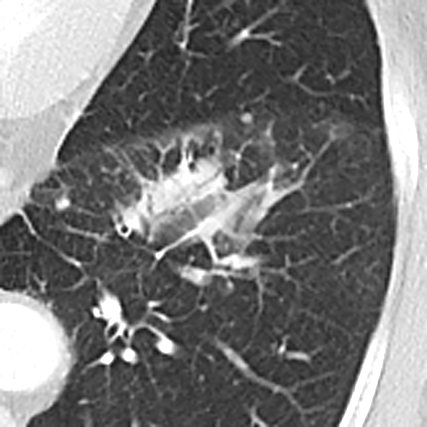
CT of the chest, transverse slice, magnified, lung window.
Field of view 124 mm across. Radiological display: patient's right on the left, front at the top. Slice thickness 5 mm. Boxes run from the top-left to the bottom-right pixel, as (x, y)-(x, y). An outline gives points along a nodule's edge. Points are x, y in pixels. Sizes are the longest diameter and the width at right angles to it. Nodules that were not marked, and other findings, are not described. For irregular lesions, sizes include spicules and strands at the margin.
On this image: At least two lesions are seen on this slice. (1) Irregular mass or group of merging nodules, 34 by 15 mm, outline (219, 158) (197, 160) (192, 173) (183, 170) (168, 181) (145, 181) (141, 203) (123, 214) (123, 223) (142, 237) (140, 220) (148, 218) (150, 202) (160, 214) (225, 188). (2) 3 mm nodule, away from the chest wall, within (241, 115)-(250, 125).
Summary: Multiple pulmonary lesions, up to 34 mm here.